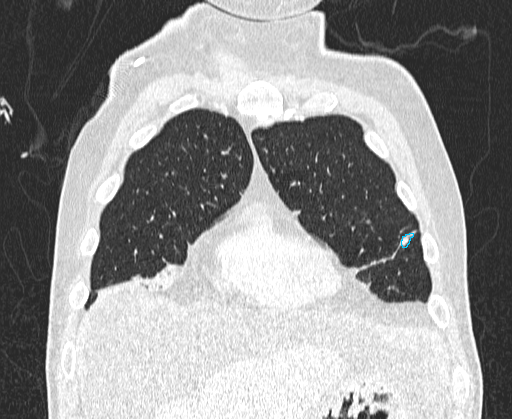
Thoracic CT with intravenous contrast, coronal reconstruction, lung window settings.
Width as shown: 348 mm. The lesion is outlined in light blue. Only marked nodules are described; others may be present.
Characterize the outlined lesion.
This plane shows an irregularly shaped solid pulmonary nodule of about 11 x 5 mm in the left lung.
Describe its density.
It is of uniform soft-tissue density and hides the vessels within it.